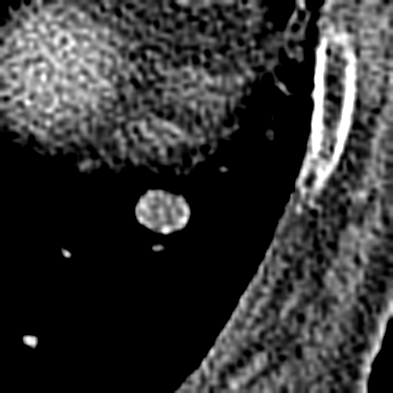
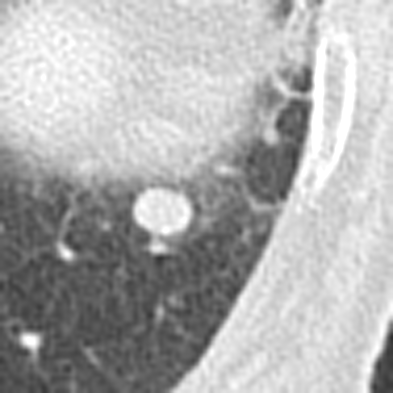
CT of the chest, one pulmonary nodule in several planes.
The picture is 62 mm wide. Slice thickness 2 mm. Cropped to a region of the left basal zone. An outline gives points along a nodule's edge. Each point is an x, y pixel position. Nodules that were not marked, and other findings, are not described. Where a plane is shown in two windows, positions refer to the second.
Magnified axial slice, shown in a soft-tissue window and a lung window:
This slice shows a solid pulmonary nodule of about 1.0 x 0.8 cm in the left basal lung. Outline: (134, 207) (134, 223) (160, 241) (195, 223) (191, 202) (175, 192) (147, 193).
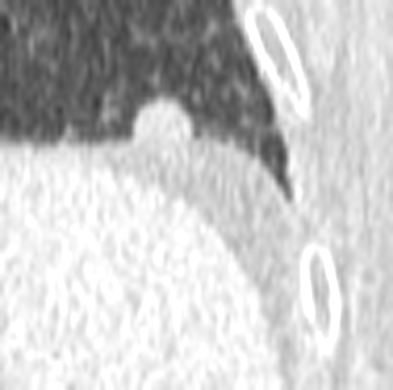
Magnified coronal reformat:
A rounded solid pulmonary nodule is seen in the left basal lung; it measures about 1.0 x 1.0 cm on this plane. Its outline runs through (151, 96) (137, 112) (136, 138) (154, 150) (184, 150) (195, 133) (194, 115) (173, 95).
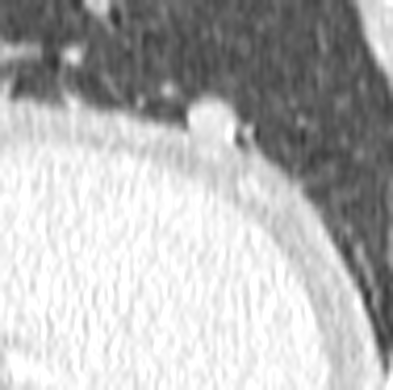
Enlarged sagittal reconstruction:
Solid pulmonary nodule in the left basal lung, about 1.0 x 0.9 cm. Its outline runs through (197, 96) (191, 116) (197, 142) (208, 150) (233, 149) (239, 130) (236, 103) (216, 94).
IMPRESSION: Solid pulmonary nodule in the left basal zone. It has a volume of about 400 mm³ and a craniocaudal extent of 9 mm.